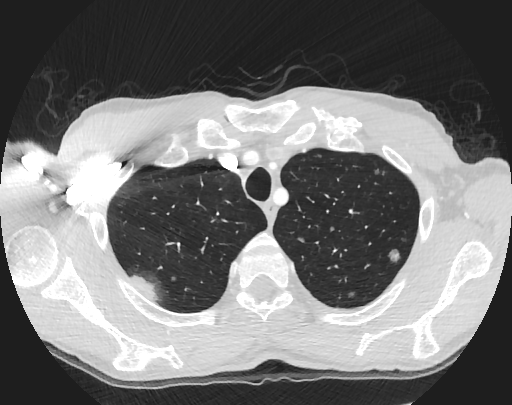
Thoracic CT, axial slice at the level of the upper lung zones, lung window.
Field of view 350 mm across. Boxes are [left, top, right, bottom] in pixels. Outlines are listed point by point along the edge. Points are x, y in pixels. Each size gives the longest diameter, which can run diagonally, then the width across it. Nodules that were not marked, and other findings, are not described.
This slice shows at least five nodules. (1) 26 by 10 mm part-solid pulmonary nodule in the right upper lung, posterior, outline 129,277 139,290 155,300 159,299 158,293 154,289 154,283 140,276. (2) 4 mm pulmonary nodule in the right upper zone, posteriorly, at (173, 278). (3) 5 mm pulmonary nodule in the left upper zone, posteriorly, close to the pleura, within [348, 292, 355, 297]. (4) Irregular nodule or cluster of touching nodules, 9 by 6 mm, in the left upper zone, anterior, within [374, 168, 385, 176]. (5) 10 by 9 mm pulmonary nodule in the left upper zone, peripheral, within [388, 249, 400, 262].